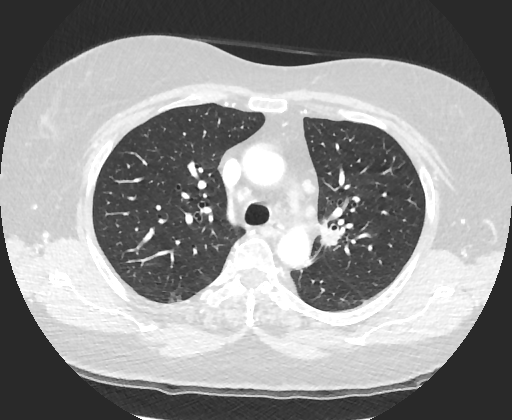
CT of the chest, axial image, lung window settings.
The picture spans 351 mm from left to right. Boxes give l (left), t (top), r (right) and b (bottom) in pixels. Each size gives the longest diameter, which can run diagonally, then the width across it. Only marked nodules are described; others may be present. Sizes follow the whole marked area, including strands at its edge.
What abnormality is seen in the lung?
Solid nodule in the left upper lobe, about 17 x 13 mm.
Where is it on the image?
Location on the image: l=320, t=222, r=339, b=244.